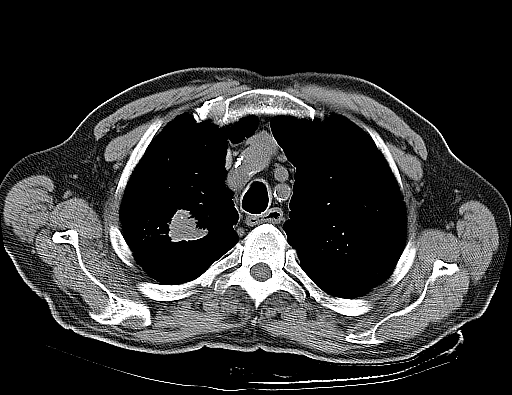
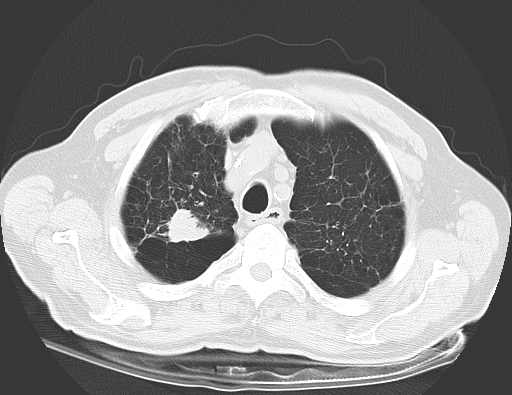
CT of the lungs, transverse slice, mediastinal window, then lung window.
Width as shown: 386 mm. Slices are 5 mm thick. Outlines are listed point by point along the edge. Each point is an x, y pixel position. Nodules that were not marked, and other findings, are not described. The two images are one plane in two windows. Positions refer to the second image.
Description: Solid mass in the right upper lung, away from the chest wall, about 3.7 x 2.7 cm. Its edge follows 161,234 166,237 169,242 177,243 183,240 191,241 199,239 208,234 209,230 189,210 185,208 178,208 172,213 170,219 166,224 167,230.
IMPRESSION: 3.7 cm solid mass in the right upper lung.